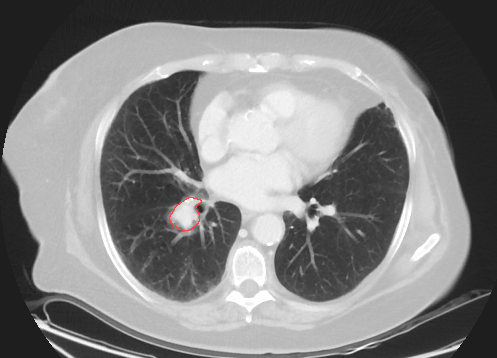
CT of the chest, contrast-enhanced, transverse slice, lung window (level -450, width 1500 HU).
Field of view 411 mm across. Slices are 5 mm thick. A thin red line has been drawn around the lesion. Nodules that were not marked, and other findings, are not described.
{"findings": "There is a solid lung mass in the right lung, measuring about 3.0 x 2.2 cm."}